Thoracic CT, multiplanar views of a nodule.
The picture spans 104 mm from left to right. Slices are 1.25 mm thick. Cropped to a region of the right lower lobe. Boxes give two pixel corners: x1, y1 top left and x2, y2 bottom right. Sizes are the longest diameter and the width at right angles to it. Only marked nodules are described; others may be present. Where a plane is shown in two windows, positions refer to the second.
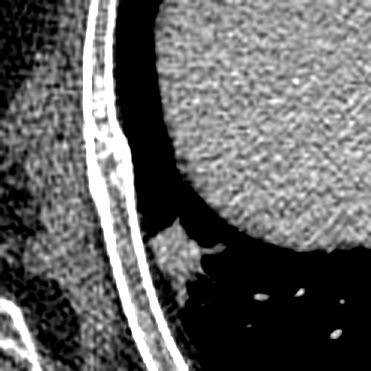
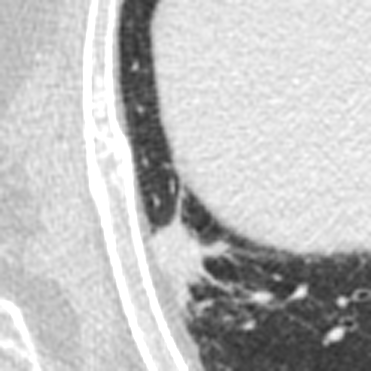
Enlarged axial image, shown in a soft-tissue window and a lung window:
Solid nodule in the right lower lobe, against the costal pleura, about 21 x 14 mm. On the soft-tissue window it remains visible, about 80 HU. It lies within x1=154 y1=226 x2=204 y2=299.
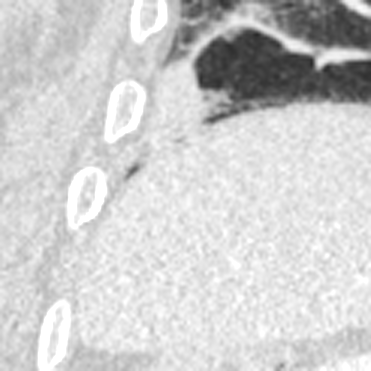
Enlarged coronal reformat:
There is a solid nodule in the right lower lobe, measuring about 24 x 18 mm. Position: x1=142 y1=75 x2=203 y2=149.
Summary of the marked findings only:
Solid nodule in the right lower lobe. It has a volume of about 2.8 mL and a craniocaudal extent of 21 mm.